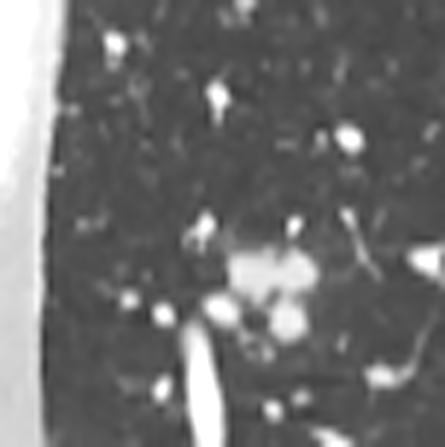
Thoracic CT, coronal reformat, magnified, lung window (level -600, width 1500 HU).
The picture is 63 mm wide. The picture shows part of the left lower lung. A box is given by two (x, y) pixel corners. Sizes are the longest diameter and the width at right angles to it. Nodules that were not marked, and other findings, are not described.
This plane shows a solid nodule of about 16 by 11 mm in the left lower lung. It is dense throughout, with no ground-glass part. It lies within (224, 254)-(317, 341).